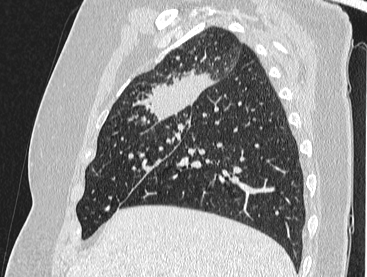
Thoracic CT, sagittal reconstruction, lung window settings.
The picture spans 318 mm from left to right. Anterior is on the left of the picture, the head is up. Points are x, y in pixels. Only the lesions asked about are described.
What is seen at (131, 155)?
Nodule in the lung, anterior, about 6 mm.